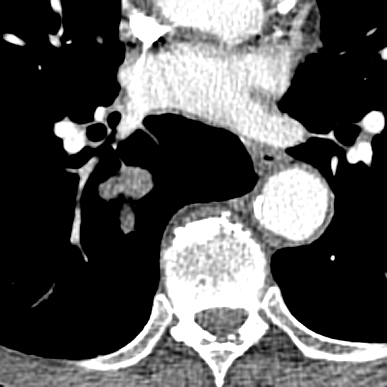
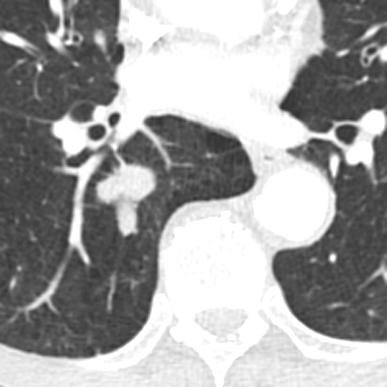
Chest CT, multiplanar views of a lung nodule.
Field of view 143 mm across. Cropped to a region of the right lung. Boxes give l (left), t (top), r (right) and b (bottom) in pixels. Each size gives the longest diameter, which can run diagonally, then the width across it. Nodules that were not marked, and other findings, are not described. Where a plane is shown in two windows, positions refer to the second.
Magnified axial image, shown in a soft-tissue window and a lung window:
This slice shows an irregularly shaped solid lung nodule of about 2.7 x 2.2 cm in the right lung. It is dense throughout, with no ground-glass part. On the soft-tissue window it remains visible, about 50 HU. It lies within l=97, t=163, r=156, b=237.
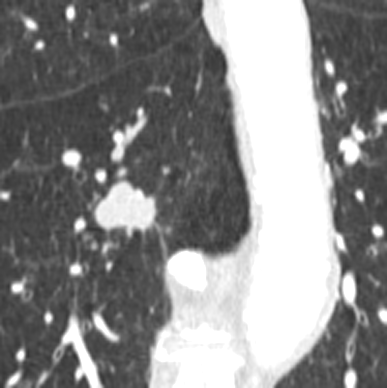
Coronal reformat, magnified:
This plane shows a solid lung nodule of about 2.2 x 1.8 cm in the right lung. Location on the image: l=97, t=182, r=156, b=231.
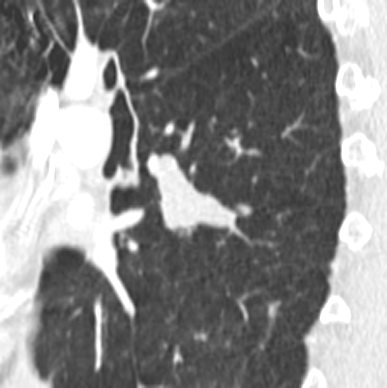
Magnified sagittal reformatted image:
Solid lung nodule in the right lung, about 3.2 x 1.8 cm. Location on the image: l=159, t=179, r=235, b=230.
IMPRESSION: Solid lung nodule in the right lung. It has a volume of about 4.2 mL and a craniocaudal extent of 20 mm.